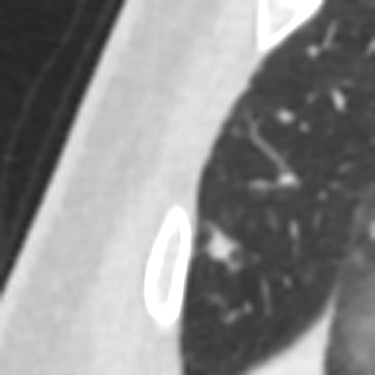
Chest CT, enlarged axial slice, lung window settings.
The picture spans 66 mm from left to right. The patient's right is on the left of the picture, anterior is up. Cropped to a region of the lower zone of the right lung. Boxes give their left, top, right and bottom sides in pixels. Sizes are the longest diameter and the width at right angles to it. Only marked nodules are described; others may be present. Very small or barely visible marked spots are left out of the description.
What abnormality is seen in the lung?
This slice shows a solid lung nodule of about 7 x 4 mm in the right lower lung.
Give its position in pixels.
Its bounding box is left=209, top=229, right=236, bottom=263.